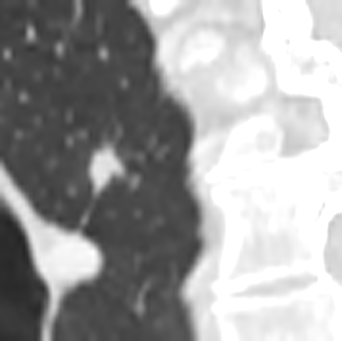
CT of the chest, targeted sagittal reformatted image, lung window.
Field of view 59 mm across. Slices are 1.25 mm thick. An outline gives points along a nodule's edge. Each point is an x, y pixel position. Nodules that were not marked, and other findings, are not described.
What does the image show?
There is a solid nodule in the lung, measuring about 8 x 6 mm.
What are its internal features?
It is dense throughout, with no ground-glass part.
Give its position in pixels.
Its outline runs through 99,145 91,158 95,187 106,188 125,164 111,145.